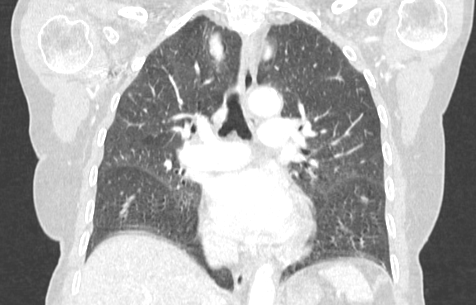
Chest CT, contrast-enhanced, coronal reconstruction, lung window.
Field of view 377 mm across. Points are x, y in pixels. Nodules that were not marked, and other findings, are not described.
On this image: A nodule is seen in the left lower lung; it measures about 6 x 4 mm on this plane. Position: (364, 198).